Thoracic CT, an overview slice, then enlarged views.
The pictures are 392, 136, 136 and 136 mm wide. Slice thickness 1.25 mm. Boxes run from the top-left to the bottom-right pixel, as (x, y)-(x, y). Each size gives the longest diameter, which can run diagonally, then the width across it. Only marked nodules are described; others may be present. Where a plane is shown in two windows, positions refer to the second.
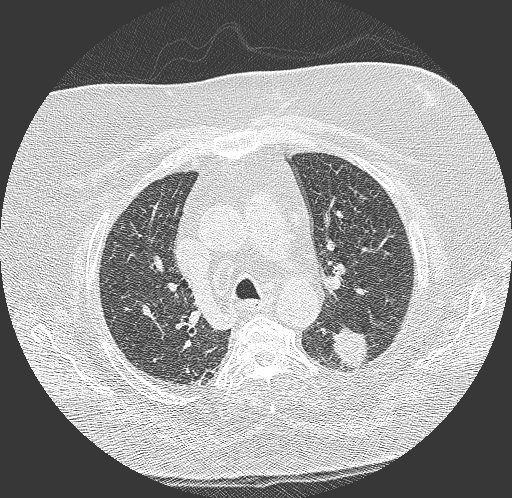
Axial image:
There is a solid mass in the upper zone of the left lung, posteriorly, measuring about 34 x 26 mm. It lies within (332, 326)-(367, 368).
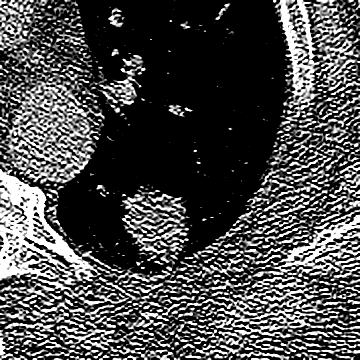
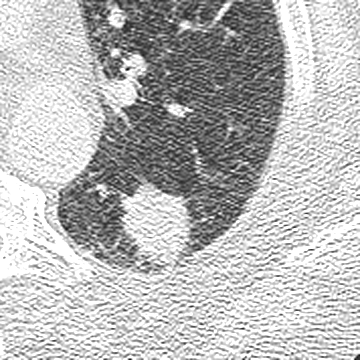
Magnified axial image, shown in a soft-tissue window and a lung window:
A solid mass is seen in the left upper lung; it measures about 34 x 26 mm on this slice. Its bounding box is (119, 181)-(191, 266).
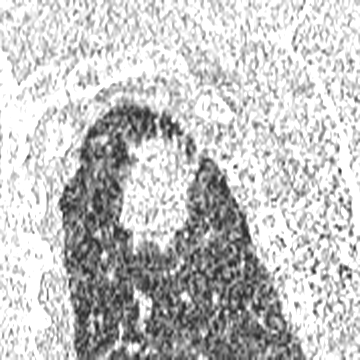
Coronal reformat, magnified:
A solid mass is seen in the left upper zone; it measures about 45 x 38 mm on this plane. Location on the image: (118, 135)-(201, 250).
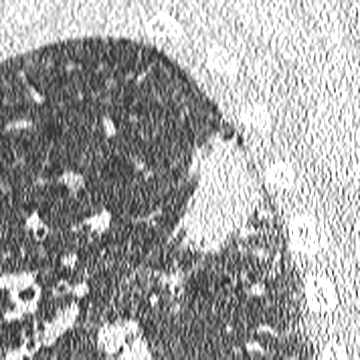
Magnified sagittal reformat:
This plane shows a solid mass of about 45 x 35 mm in the upper zone of the left lung. Position: (177, 135)-(272, 253).
Impression: Solid mass in the left upper zone. It has a volume of about 21 mL and a craniocaudal extent of 50 mm.